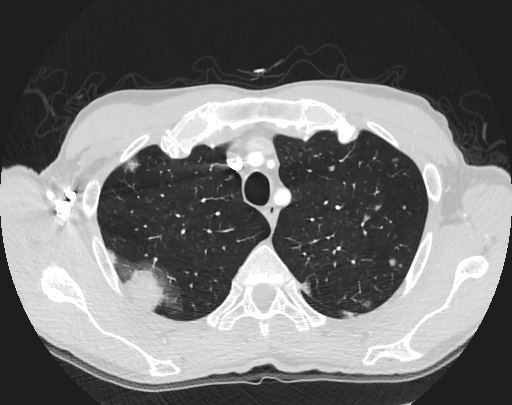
CT of the chest, transverse slice, lung window (level -450, width 1500 HU).
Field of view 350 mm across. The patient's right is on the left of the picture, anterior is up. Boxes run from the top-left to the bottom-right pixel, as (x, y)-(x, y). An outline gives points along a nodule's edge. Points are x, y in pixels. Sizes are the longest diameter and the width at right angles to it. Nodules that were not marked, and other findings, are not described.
On this image: At least eight lesions are seen on this slice. (1) Nodule, 12 by 10 mm, in the right upper lung, anterior, abutting the pleura, outline (134, 157) (124, 164) (126, 171) (133, 172) (140, 166) (140, 164). (2) Part-solid mass, 65 by 31 mm, in the right upper lung, posteriorly, in contact with the chest wall pleura, outline (106, 249) (127, 290) (136, 302) (152, 310) (156, 310) (163, 301) (170, 311) (176, 311) (180, 308) (180, 292) (176, 284) (159, 263) (151, 259) (130, 261). (3) 9 by 7 mm nodule in the left upper zone, posterior, against the mediastinum or hilum, within (301, 281)-(310, 293). (4) Nodule, 5 mm, in the upper zone of the left lung, anteriorly, surrounded by aerated lung, within (328, 166)-(335, 172). (5) 12 by 6 mm cluster of touching nodules or irregular nodule in the left upper zone, posterior, outline (341, 309) (344, 317) (352, 316) (358, 313) (349, 312). (6) Nodule, 6 mm, in the left upper lung, posteriorly, subpleural, within (362, 301)-(371, 307). (7) 6 mm nodule in the upper zone of the left lung, close to the pleura, within (390, 259)-(396, 267). (8) 4 mm nodule in the left upper zone, subpleural, at (401, 265).
Impression: Multiple pulmonary lesions in both lungs, up to 65 mm here.